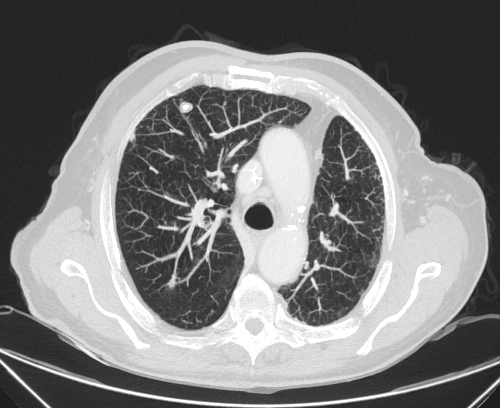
CT of the chest with intravenous contrast, axial maximum intensity projection, 11 mm slab, lung window.
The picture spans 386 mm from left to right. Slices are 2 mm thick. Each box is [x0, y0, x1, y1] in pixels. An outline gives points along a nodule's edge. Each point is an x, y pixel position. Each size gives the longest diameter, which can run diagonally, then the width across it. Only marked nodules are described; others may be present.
- Findings: This projection shows three pulmonary nodules. (1) Solid pulmonary nodule, 19 by 10 mm, in the right upper lobe, anteriorly, within [125, 121, 136, 142]. (2) Solid pulmonary nodule, 13 by 8 mm, in the right upper lung, posteriorly, within [166, 275, 176, 290]. (3) 13 by 11 mm pulmonary nodule in the right upper lobe, anteriorly, outline 179,102 179,110 182,114 188,113 194,107 194,105 188,101.
- Impression: Multiple pulmonary nodules in the right lung, up to 19 mm here.